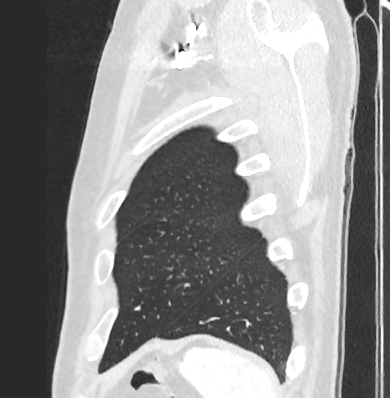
Thoracic CT with intravenous contrast, sagittal reformatted image, lung window settings.
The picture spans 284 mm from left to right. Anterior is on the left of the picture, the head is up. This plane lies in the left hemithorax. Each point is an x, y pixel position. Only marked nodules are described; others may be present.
Description: There is a pulmonary nodule in the lower zone of the left lung, anteriorly, measuring about 4 mm. Location on the image: (138, 308).